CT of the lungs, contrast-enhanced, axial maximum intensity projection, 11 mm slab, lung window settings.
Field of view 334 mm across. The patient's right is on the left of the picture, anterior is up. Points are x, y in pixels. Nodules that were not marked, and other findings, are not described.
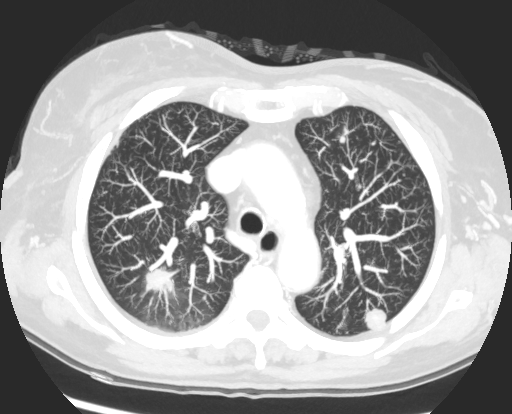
FINDINGS: Three nodules are seen on this projection. (1) 21 x 18 mm solid nodule in the right lung, posteriorly, at (158, 280). (2) Solid nodule, 5 mm, in the left upper lobe, anteriorly, at (343, 139). (3) 16 x 15 mm solid nodule in the left upper lung, posterior, at (375, 319).
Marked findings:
Multiple pulmonary nodules in both lungs, up to 21 mm here.